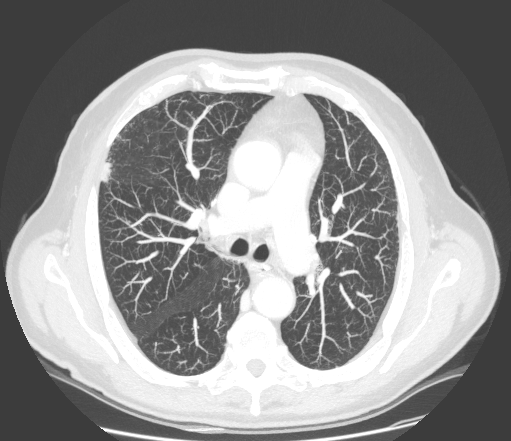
Chest CT with intravenous contrast, axial MIP over 11 mm, lung window settings.
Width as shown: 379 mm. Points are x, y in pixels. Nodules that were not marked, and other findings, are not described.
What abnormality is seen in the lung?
Lesion in the right lung, anteriorly, about 18 x 9 mm.
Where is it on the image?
It lies at (106, 173).